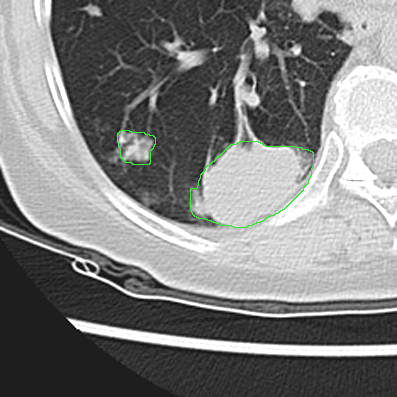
CT of the lungs, magnified transverse slice, lung window settings.
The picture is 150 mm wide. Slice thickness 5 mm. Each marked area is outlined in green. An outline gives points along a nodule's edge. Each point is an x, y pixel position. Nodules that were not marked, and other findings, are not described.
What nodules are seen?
This slice shows two pulmonary lesions. (1) Solid nodule, 1.5 x 1.3 cm, outline (120, 133) (122, 156) (133, 162) (148, 162) (148, 150) (153, 143) (153, 138) (143, 134). (2) 5.0 x 3.0 cm solid mass, outline (311, 153) (293, 148) (265, 148) (257, 143) (231, 146) (207, 168) (198, 190) (192, 190) (192, 209) (199, 216) (221, 223) (245, 225) (283, 207) (301, 189) (309, 174).